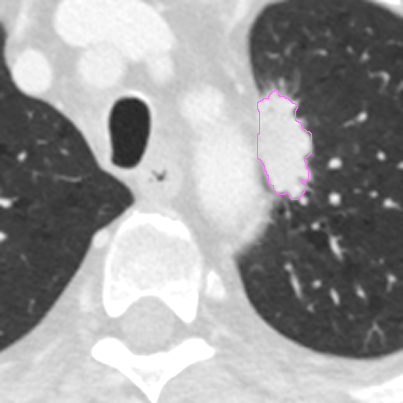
CT of the lungs, magnified axial image, lung window (level -500, width 1500 HU).
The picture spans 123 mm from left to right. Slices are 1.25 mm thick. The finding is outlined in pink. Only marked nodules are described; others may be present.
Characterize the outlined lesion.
There is a solid mass in the lung, abutting the mediastinal or hilar structures, measuring about 33 x 16 mm.
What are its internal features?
It is dense throughout, with no ground-glass part.